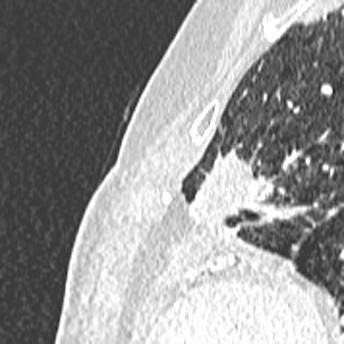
Chest CT, sagittal reconstruction, magnified, lung window (level -600, width 1600 HU).
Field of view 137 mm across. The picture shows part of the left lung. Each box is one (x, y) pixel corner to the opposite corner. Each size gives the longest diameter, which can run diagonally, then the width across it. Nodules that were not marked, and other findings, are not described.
FINDINGS: There is a solid mass in the left lung, measuring about 28 x 26 mm. It is of uniform soft-tissue density and hides the vessels within it. Location on the image: (197, 156) to (261, 221).